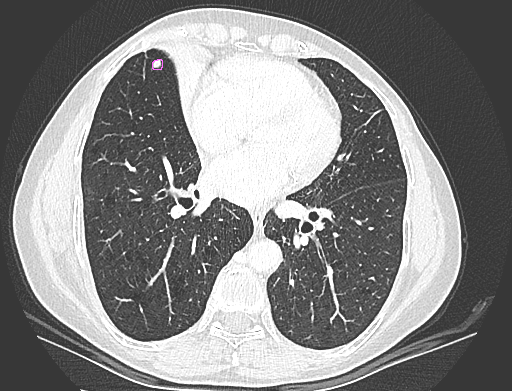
CT of the chest with intravenous contrast, axial image, lung window (level -600, width 1500 HU).
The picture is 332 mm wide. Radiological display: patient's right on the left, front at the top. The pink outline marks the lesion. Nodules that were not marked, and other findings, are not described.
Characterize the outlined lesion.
There is a solid pulmonary nodule in the right lung, anterior, subpleural, measuring about 6 mm.
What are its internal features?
Distance to the pleura is about 6 mm.